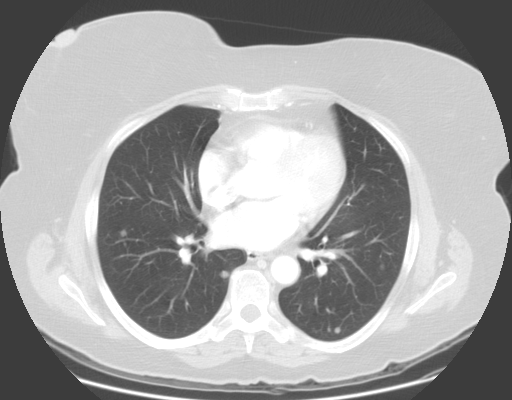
Chest CT, contrast-enhanced, transverse slice at the level of the middle lung zones, lung window.
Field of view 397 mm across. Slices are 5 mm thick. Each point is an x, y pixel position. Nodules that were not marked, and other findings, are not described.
Findings: This slice shows five pulmonary nodules. (1) Nodule, 5 mm, in the mid zone of the right lung, away from the chest wall, at (123, 233). (2) Nodule, 9 by 7 mm, in the right mid lung, posterior, against the mediastinum or hilum, at (224, 274). (3) Nodule, 3 mm, in the mid zone of the left lung, posterior, at (329, 330). (4) Nodule, 6 mm, in the left mid lung, posterior, peripheral, at (337, 330). (5) 4 mm nodule in the left mid zone, at (382, 266).
Conclusion: Five pulmonary nodules in both lungs, the largest 9 mm on this slice.